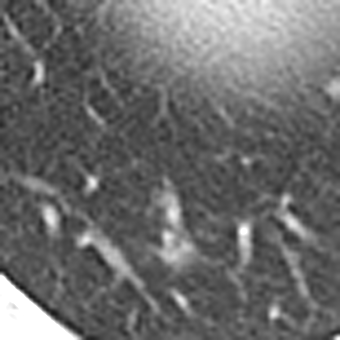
Chest CT, targeted axial slice, lung window (level -550, width 1400 HU).
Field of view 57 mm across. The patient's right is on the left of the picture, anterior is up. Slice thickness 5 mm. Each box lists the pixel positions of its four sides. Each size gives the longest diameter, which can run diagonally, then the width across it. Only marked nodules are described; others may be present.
Description: There is a nodule in the lung, measuring about 8 mm. It lies within left=159, top=231, right=202, bottom=273.